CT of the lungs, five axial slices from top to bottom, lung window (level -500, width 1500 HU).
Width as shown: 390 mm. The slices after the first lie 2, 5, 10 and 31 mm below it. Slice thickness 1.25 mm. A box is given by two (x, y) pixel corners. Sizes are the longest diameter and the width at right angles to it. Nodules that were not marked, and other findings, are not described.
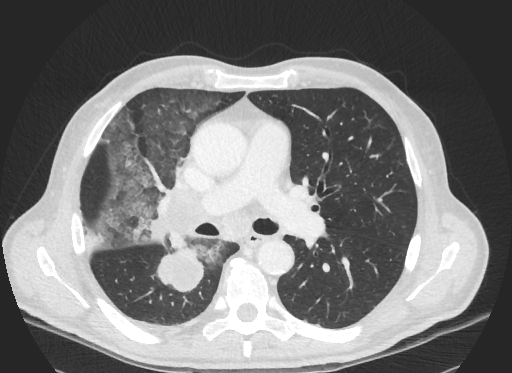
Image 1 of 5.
There is a solid mass in the right lung, posterior, abutting the mediastinal or hilar structures, measuring about 3.4 x 3.2 cm. It lies within (159, 249)-(202, 291).
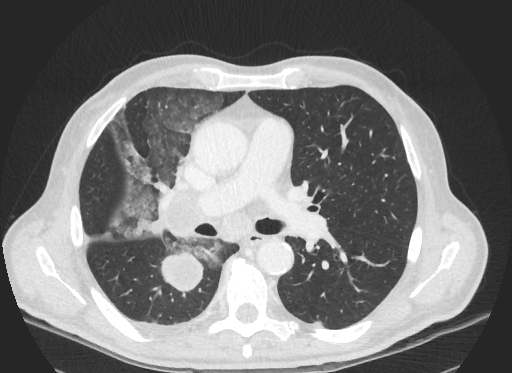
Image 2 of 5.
It measures about 3.1 x 2.8 cm on this slice. Position: (163, 253)-(202, 290).
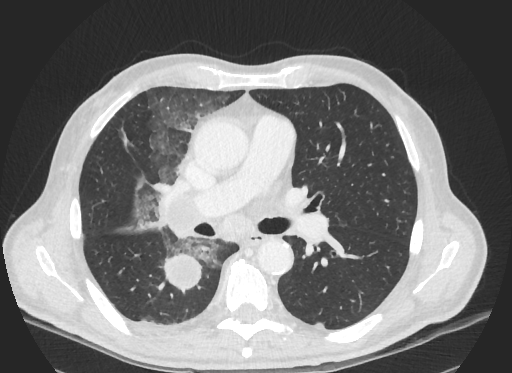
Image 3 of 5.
About 3.0 x 2.6 cm here. Position: (166, 256)-(200, 291).
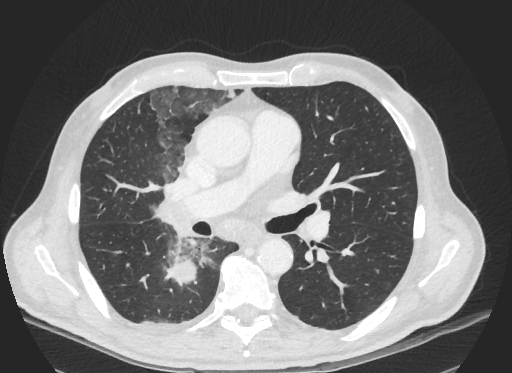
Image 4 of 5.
At this level it is about 2.4 x 1.6 cm. It lies within (166, 260)-(195, 284).
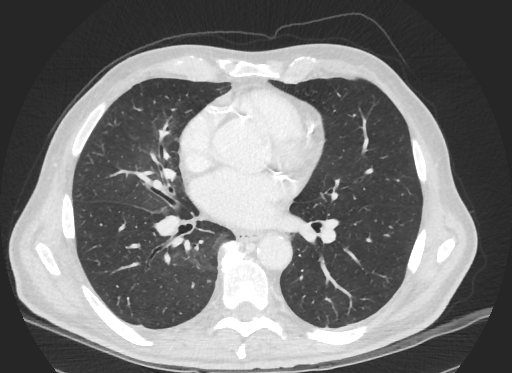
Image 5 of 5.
No nodule is marked on this slice.
Impression: Solid mass in the right lung, up to 3.4 cm on these images.